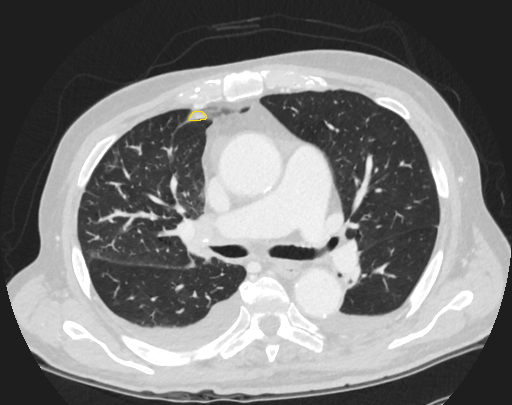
Thoracic CT, transverse slice, lung window (level -450, width 1500 HU).
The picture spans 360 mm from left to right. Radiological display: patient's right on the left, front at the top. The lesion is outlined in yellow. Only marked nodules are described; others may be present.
Description: There is a solid pulmonary nodule in the right lung, anterior, measuring about 1.1 x 0.6 cm.
Impression: Right lung: solid pulmonary nodule, 1.1 cm.